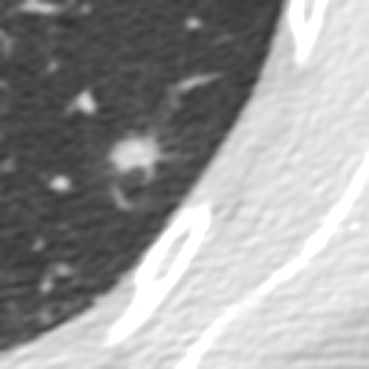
CT of the lungs, enlarged axial image, lung window (level -500, width 1500 HU).
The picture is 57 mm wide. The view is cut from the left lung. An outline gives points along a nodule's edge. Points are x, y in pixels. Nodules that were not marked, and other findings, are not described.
- Findings: Lung nodule in the left lung, peripheral, about 5 mm.
- Position: Its edge follows 123,151 124,165 150,163 150,153 137,144.